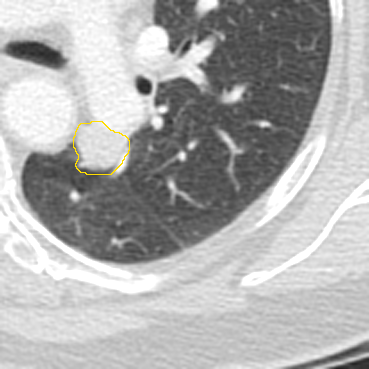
Chest CT, enlarged transverse slice, lung window (level -500, width 1500 HU).
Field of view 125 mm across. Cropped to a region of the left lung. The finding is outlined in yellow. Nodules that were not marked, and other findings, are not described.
This slice shows a solid nodule of about 19 x 19 mm in the left lung.